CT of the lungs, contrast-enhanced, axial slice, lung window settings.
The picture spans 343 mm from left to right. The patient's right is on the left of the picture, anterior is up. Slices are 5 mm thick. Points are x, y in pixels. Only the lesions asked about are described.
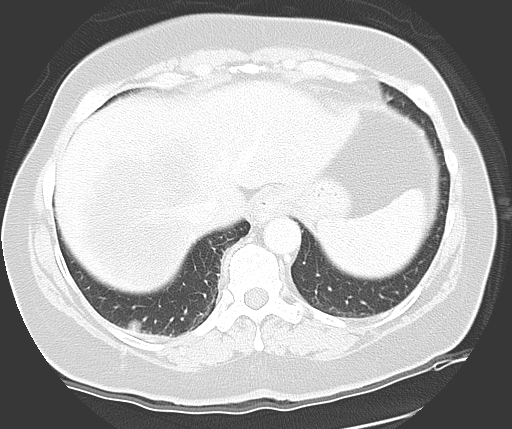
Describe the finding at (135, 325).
Solid lung nodule in the right basal lung, posteriorly, against the costal pleura, about 11 x 8 mm.